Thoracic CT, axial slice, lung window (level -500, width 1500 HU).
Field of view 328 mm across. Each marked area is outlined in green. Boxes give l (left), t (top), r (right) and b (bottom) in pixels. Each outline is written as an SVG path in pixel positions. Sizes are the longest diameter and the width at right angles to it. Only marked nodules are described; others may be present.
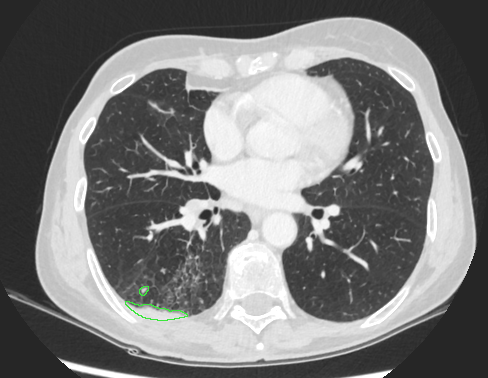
On this image: This slice shows two pulmonary lesions. (1) 6 x 4 mm solid nodule in the right lung, posterior, within l=140, t=287, r=147, b=294. (2) 42 x 9 mm elongated, band-like lesion in the mid zone of the right lung, posteriorly, outline M126 302L132 309L146 317L166 319L186 315L179 311L169 312L167 310L158 309L150 305L138 306Z.
Summary: Multiple pulmonary lesions in the right lung, up to 42 mm here.